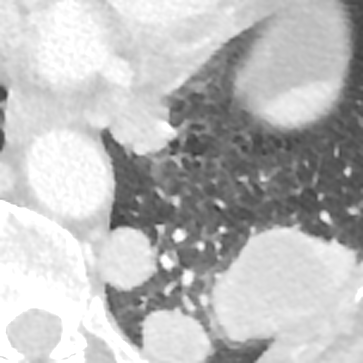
Chest CT, targeted transverse slice, lung window settings.
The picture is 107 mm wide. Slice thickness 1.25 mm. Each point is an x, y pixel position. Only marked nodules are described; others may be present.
Description: There are four pulmonary lesions on this slice. (1) Solid nodule, 1.9 x 1.6 cm, at (128, 261). (2) 1.9 x 1.5 cm solid nodule, at (149, 127). (3) 2.3 x 1.6 cm solid nodule, at (173, 336). (4) 4.4 x 2.8 cm solid mass, at (282, 277).
Impression: Four pulmonary lesions, the largest 4.4 cm on this slice.